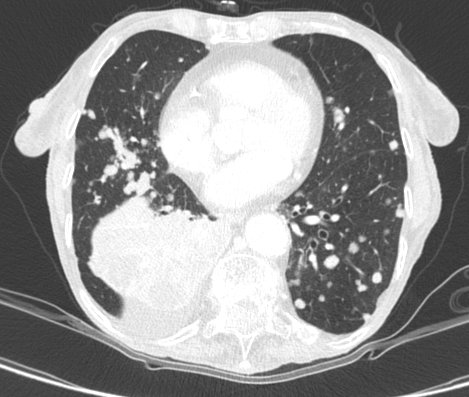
Thoracic CT with intravenous contrast, axial slice, lung window settings.
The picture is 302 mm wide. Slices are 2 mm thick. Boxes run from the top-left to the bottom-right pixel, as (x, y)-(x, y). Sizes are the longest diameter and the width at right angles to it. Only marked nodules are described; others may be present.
On this image: There is a solid lung nodule in the left lower lobe, posteriorly, measuring about 6 mm. It is larger on the slices below. Location on the image: (349, 243)-(358, 253).